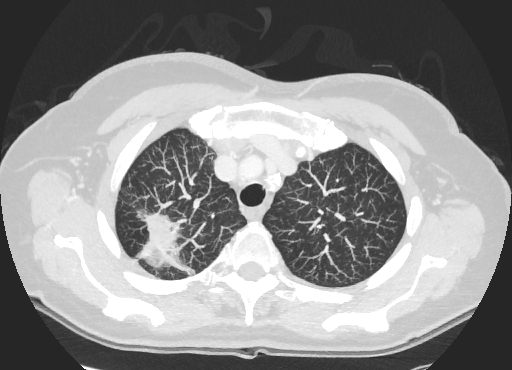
CT of the lungs with intravenous contrast, 9 mm axial MIP, lung window (level -500, width 1500 HU).
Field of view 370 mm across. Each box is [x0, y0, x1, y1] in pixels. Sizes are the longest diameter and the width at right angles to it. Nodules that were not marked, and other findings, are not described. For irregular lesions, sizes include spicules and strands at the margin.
FINDINGS: An irregularly shaped solid mass is seen in the right upper zone; it measures about 64 x 42 mm on this projection. Location on the image: [135, 209, 193, 277].
Impression: 64 mm solid mass in the right upper lung.